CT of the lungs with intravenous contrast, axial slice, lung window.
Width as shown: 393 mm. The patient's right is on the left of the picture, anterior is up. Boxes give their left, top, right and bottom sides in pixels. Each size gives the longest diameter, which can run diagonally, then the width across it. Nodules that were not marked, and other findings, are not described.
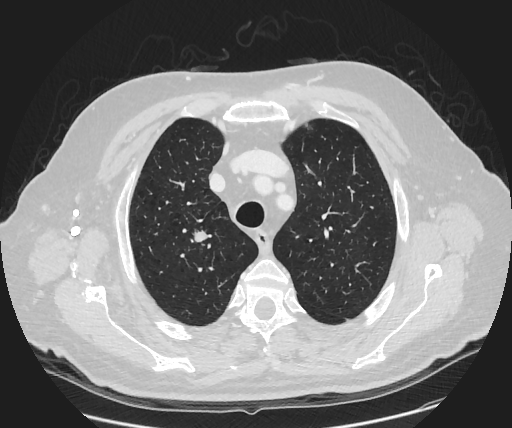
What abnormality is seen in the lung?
A solid pulmonary nodule is seen in the right upper lobe, surrounded by aerated lung; it measures about 1.2 x 1.0 cm on this slice.
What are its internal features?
It is of uniform soft-tissue density and hides the vessels within it.
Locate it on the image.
Its bounding box is left=193, top=230, right=208, bottom=242.